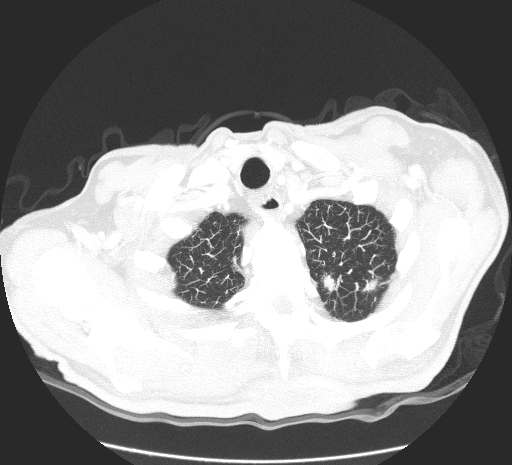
CT of the lungs, axial maximum intensity projection, 11 mm slab, lung window (level -550, width 1400 HU).
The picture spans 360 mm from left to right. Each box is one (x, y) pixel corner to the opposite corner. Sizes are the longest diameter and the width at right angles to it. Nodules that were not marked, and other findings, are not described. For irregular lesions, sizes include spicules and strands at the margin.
FINDINGS: Two nodules are seen on this projection. (1) 1.4 x 1.0 cm solid nodule in the left lung, posteriorly, within (323, 275) to (339, 293). (2) Solid nodule, 1.7 x 0.9 cm, in the left lung, posterior, within (362, 276) to (380, 292).
Conclusion: Multiple pulmonary nodules in the left lung, up to 1.7 cm here.